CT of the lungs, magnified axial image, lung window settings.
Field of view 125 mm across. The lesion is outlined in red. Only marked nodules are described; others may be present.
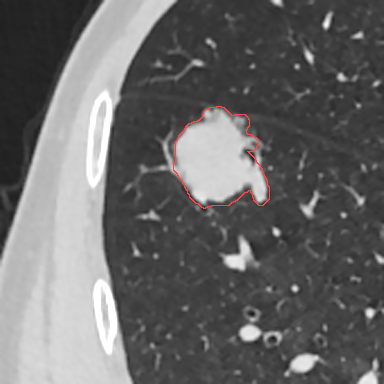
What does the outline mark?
Solid mass in the lung, away from the chest wall, about 35 x 29 mm.